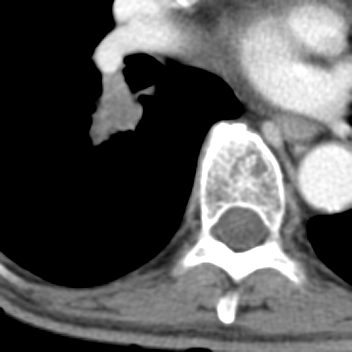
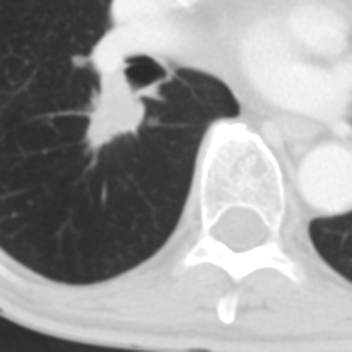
CT of the lungs, transverse slice, magnified, shown in a soft-tissue window and a lung window.
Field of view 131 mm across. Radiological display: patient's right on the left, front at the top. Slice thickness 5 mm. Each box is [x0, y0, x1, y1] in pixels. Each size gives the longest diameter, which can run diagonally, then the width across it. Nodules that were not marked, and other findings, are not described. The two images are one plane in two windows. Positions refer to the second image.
On this image: This slice shows two pulmonary lesions. (1) 0.6 x 0.5 cm nodule, against the mediastinum or hilum, within [73, 57, 88, 68]. (2) Solid mass, 3.4 x 2.2 cm, within [86, 73, 144, 156].
Impression: Two pulmonary lesions, the largest 3.4 cm on this slice.